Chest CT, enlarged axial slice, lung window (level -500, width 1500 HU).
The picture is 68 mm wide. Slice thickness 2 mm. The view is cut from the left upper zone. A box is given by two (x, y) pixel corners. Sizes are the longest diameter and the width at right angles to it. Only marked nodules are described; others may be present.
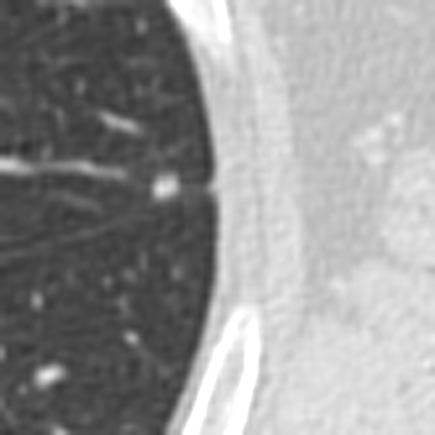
Findings: There is a pulmonary nodule in the left upper lung, measuring about 4 x 2 mm. Location on the image: (154, 183)-(181, 198).